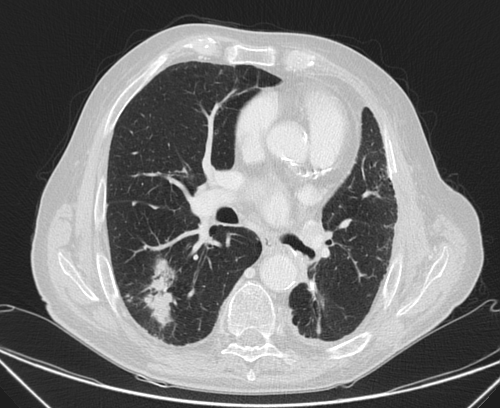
CT of the chest with intravenous contrast, an overview slice, then enlarged views.
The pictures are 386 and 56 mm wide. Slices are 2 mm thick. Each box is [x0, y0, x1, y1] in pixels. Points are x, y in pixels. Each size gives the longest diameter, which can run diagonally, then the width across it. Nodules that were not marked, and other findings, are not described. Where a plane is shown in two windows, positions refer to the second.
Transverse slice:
There are two pulmonary lesions on this slice. (1) 0.6 x 0.4 cm nodule in the right mid zone, surrounded by aerated lung, at (133, 203). (2) Solid lung mass, 5.5 x 2.8 cm, in the right mid lung, posteriorly, within [141, 257, 176, 328].
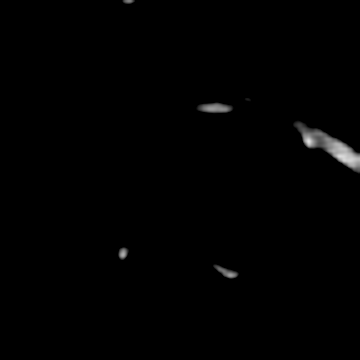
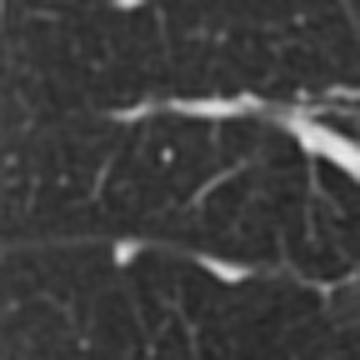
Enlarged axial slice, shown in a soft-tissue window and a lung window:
This slice shows a nodule of about 0.6 x 0.4 cm in the mid zone of the right lung, surrounded by aerated lung. It lies within [110, 240, 139, 269].
IMPRESSION: Two lesions are seen on these slices in the right lung.